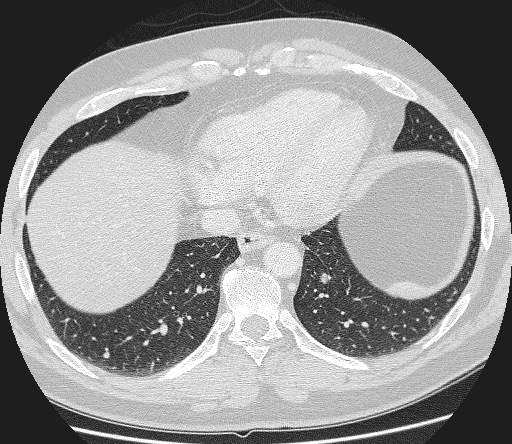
Thoracic CT, contrast-enhanced, axial image, lung window.
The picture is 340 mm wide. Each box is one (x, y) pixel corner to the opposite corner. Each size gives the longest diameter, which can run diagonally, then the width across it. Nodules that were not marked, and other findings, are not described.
A solid nodule is seen in the left basal lung, away from the chest wall; it measures about 8 mm on this slice. It is of uniform soft-tissue density and hides the vessels within it. Location on the image: (322, 273) to (331, 284).